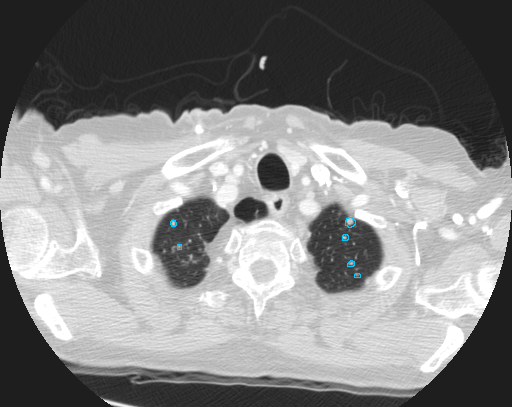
CT of the lungs with intravenous contrast, transverse slice, lung window settings.
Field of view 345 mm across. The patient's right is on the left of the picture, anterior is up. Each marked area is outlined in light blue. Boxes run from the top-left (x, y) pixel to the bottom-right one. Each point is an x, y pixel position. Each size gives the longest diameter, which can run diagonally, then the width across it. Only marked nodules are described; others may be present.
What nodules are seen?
Six nodules are seen on this slice. (1) 3 mm nodule in the right apical lung, anteriorly, subpleural, at (173, 223). (2) Nodule, 3 mm, in the right apical zone, at (179, 246). (3) 4 mm nodule in the left apical lung, at (344, 237). (4) 6 mm nodule in the apical zone of the left lung, against the costal pleura, within (346, 218) to (354, 226). (5) 4 mm nodule in the left apical zone, posteriorly, at (351, 263). (6) 3 mm nodule in the left apical zone, posterior, close to the pleura, at (357, 275).